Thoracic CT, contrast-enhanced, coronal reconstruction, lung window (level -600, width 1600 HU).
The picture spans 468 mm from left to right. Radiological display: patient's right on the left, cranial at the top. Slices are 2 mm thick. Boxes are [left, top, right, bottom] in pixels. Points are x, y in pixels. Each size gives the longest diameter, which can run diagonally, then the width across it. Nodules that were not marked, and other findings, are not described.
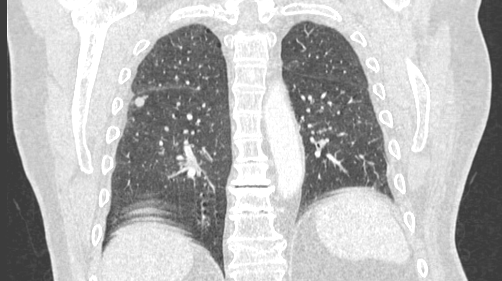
There are two pulmonary nodules on this plane. (1) 1.0 x 0.9 cm solid nodule in the right mid zone, within [135, 97, 144, 106]. (2) Nodule, 0.4 x 0.4 cm, in the right mid zone, at (166, 128).